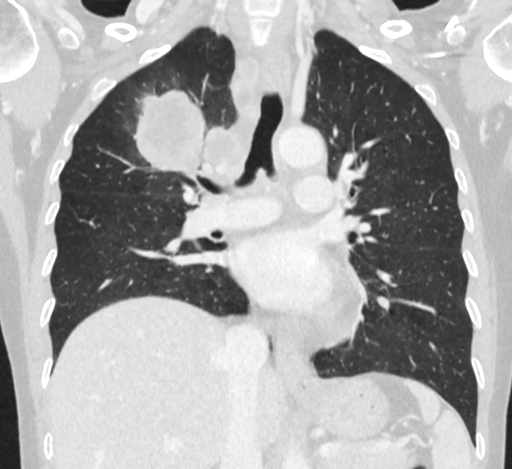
Thoracic CT, coronal reconstruction, lung window (level -450, width 1500 HU).
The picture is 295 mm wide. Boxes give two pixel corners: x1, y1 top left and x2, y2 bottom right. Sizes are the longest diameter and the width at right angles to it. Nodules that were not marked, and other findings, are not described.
This plane shows a solid mass of about 54 x 44 mm in the upper zone of the right lung. It is dense throughout, with no ground-glass part. Its bounding box is x1=134 y1=89 x2=205 y2=171. A lung mass over 3 cm is treated as cancer until proven otherwise and usually needs PET/CT and tissue sampling.